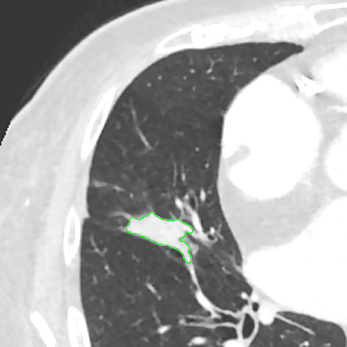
Chest CT, enlarged axial image, lung window (level -600, width 1500 HU).
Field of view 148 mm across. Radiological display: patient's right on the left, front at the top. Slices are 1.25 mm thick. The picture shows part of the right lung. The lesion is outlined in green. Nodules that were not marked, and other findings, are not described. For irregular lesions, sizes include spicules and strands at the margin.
- Findings: There is a solid mass in the right lung, measuring about 30 by 16 mm.